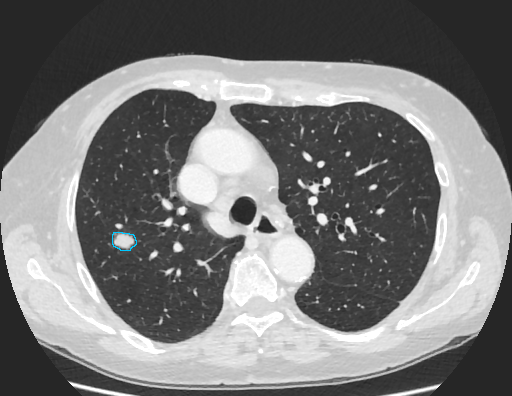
Chest CT, axial image, lung window settings.
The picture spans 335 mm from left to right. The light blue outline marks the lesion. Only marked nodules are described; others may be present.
A solid nodule is seen in the right lung; it measures about 1.6 x 1.1 cm on this slice.